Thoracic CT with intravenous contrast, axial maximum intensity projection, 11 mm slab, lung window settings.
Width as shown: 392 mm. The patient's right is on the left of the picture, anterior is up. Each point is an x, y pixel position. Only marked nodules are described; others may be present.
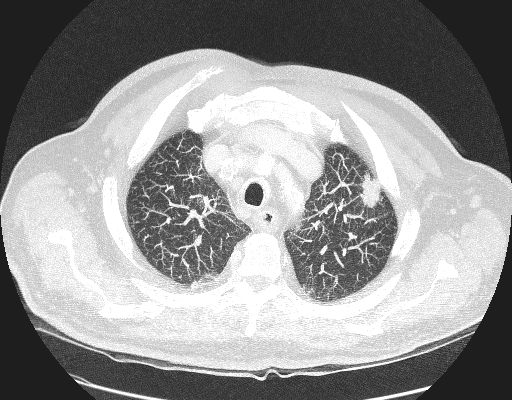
Description: A solid lung nodule is seen in the left lung; it measures about 2.8 x 2.0 cm on this projection. It lies at (372, 188).
IMPRESSION: Left lung: solid lung nodule, 2.8 cm.